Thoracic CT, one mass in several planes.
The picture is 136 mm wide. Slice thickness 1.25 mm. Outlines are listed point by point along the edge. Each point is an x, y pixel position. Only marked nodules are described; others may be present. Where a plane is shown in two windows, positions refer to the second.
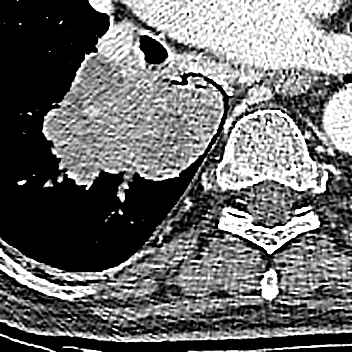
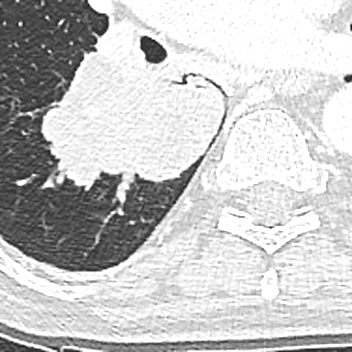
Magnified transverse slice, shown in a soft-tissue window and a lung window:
There is a solid mass in the lung, against the mediastinum or hilum, measuring about 7.1 x 6.0 cm. On the soft-tissue window it remains visible, about 80 HU. Its outline runs through 43,122 45,145 75,184 88,190 102,173 120,173 125,202 135,177 168,181 201,160 222,100 203,79 171,81 130,56 115,62 90,52.
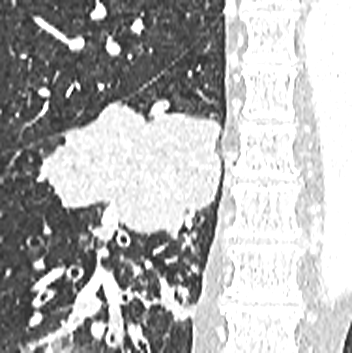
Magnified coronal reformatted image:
Solid mass in the lung, about 7.1 x 5.4 cm. Its outline runs through 44,159 42,174 61,203 104,203 136,232 183,226 222,180 217,122 170,113 166,100 147,117 116,100.
Conclusion: Solid mass in the lung. It has a volume of about 79 mL and a craniocaudal extent of 51 mm.